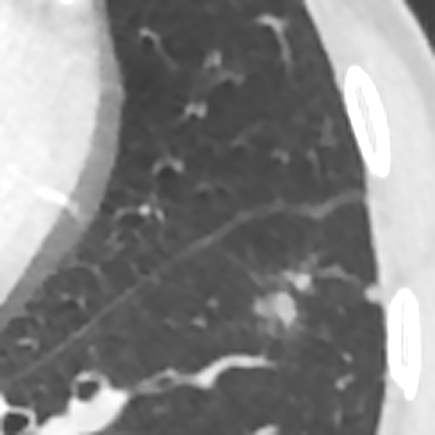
Thoracic CT, series of five magnified axial images, cranial to caudal, lung window (level -600, width 1600 HU).
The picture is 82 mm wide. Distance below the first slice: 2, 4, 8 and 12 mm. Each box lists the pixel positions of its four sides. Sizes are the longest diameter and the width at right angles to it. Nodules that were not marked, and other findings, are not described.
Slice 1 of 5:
Two nodules are seen on this slice. (1) 0.9 x 0.7 cm solid nodule, within left=257, top=287, right=299, bottom=327. (2) 0.5 x 0.4 cm nodule, abutting the pleura, within left=364, top=282, right=384, bottom=306.
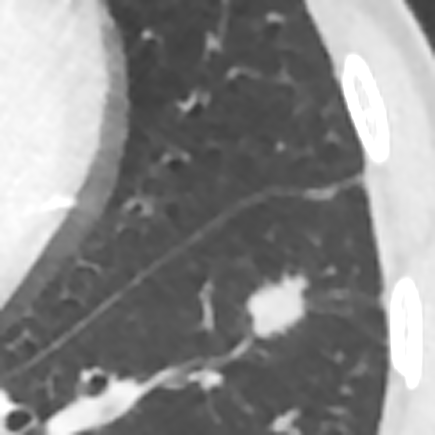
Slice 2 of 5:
Solid nodule in the lung, about 1.5 x 1.2 cm. Location on the image: left=246, top=275, right=311, bottom=345.
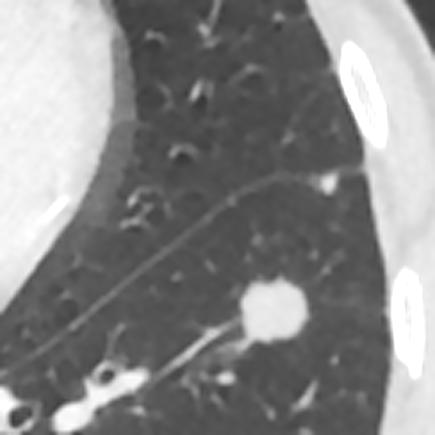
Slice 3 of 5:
Solid nodule in the lung, about 1.7 x 1.4 cm. It is of uniform soft-tissue density and hides the vessels within it. Its bounding box is left=239, top=275, right=313, bottom=355.
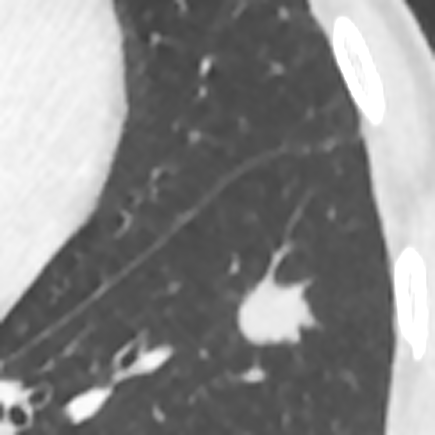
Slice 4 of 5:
Solid nodule in the lung, about 1.7 x 1.5 cm. It lies within left=239, top=271, right=320, bottom=348.
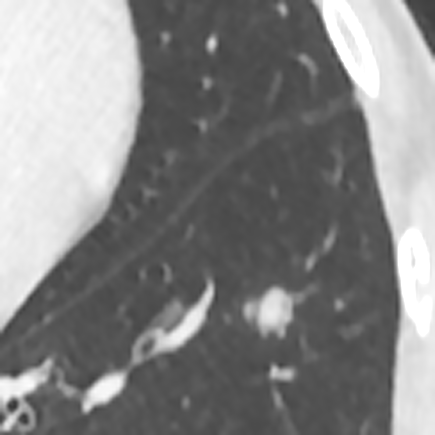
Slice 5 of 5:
Solid nodule in the lung, about 1.3 x 1.0 cm. Position: left=242, top=285, right=305, bottom=341.
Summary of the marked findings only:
These slices show two nodules.